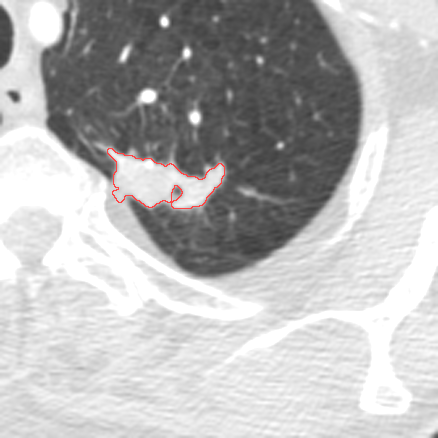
Chest CT, transverse slice, magnified, lung window settings.
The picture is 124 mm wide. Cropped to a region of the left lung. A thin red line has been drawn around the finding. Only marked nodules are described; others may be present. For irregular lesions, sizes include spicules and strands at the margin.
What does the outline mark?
There is a solid mass in the left lung, measuring about 3.3 x 1.6 cm.